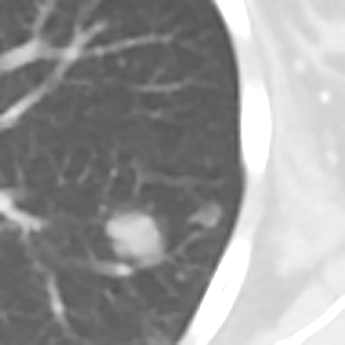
Thoracic CT, magnified axial image, lung window (level -600, width 1500 HU).
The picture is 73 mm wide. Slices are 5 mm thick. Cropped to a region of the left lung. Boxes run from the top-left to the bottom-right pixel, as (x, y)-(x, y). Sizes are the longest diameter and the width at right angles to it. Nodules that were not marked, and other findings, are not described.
- Findings: There are two pulmonary nodules on this slice. (1) Solid nodule, 17 x 11 mm, in the left lung, within (106, 213)-(171, 271). (2) 7 x 5 mm nodule in the left lung, peripheral, within (191, 209)-(223, 230).
- Impression: Two pulmonary nodules, the largest 17 mm on this slice.